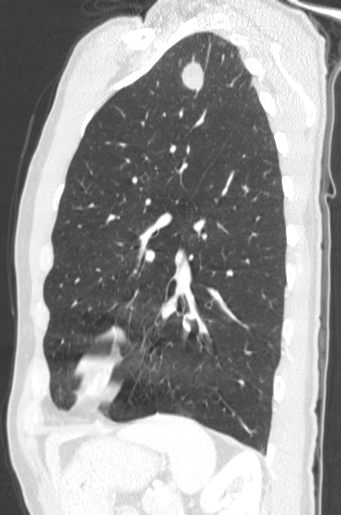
CT of the lungs, sagittal reconstruction, lung window.
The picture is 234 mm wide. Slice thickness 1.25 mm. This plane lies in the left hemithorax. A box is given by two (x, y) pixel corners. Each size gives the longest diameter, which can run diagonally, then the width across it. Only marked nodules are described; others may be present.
- Findings: Solid pulmonary nodule in the left upper lobe, about 19 by 16 mm.
- Position: (182, 62)-(204, 88).
- Impression: Left upper lobe: solid pulmonary nodule, 19 mm.